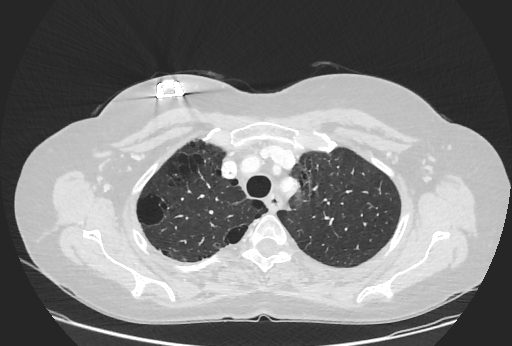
Thoracic CT, contrast-enhanced, series of five axial images, cranial to caudal, lung window (level -500, width 1500 HU).
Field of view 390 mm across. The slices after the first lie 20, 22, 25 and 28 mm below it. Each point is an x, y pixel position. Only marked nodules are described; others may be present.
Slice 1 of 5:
No nodule is marked on this slice.
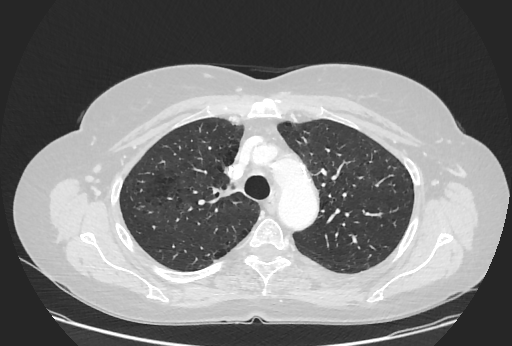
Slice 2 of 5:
There is a solid nodule in the right upper lobe, measuring about 13 x 8 mm. Location on the image: (228, 192).
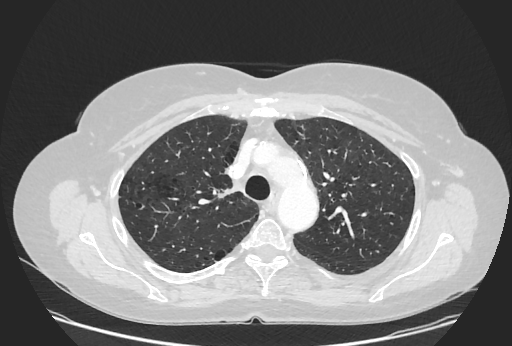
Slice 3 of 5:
About 13 x 6 mm here. It is larger on the slices above. Position: (229, 192).
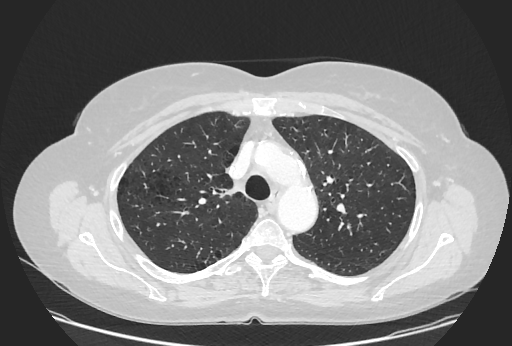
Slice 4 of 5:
About 9 x 5 mm here. It is larger on the slices above. Position: (232, 192).
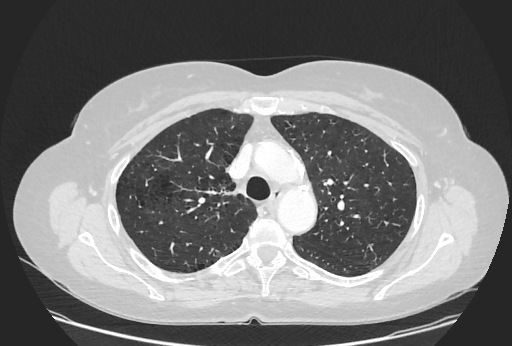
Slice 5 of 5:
The nodule measures about 8 x 4 mm here. This slice passes near its lower edge. Location on the image: (236, 192).
Conclusion: Solid nodule in the right upper lobe, up to 13 mm on these images.